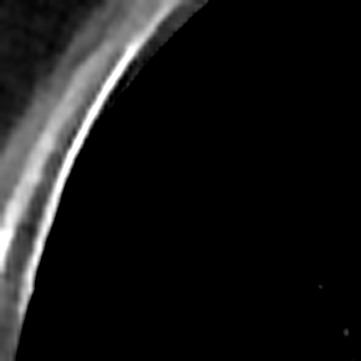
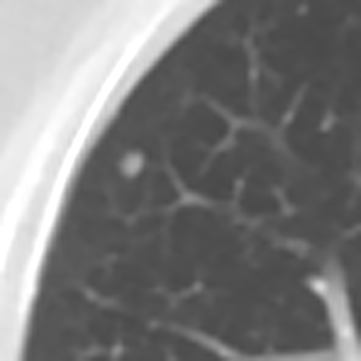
CT of the lungs, enlarged axial slice, shown in a soft-tissue window and a lung window.
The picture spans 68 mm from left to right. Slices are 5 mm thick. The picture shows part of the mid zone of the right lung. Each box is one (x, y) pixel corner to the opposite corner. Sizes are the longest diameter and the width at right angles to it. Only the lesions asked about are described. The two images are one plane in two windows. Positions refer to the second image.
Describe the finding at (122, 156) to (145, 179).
Pulmonary nodule in the right mid lung, close to the pleura, about 0.6 x 0.4 cm. It lies about 6 mm from the chest wall pleura.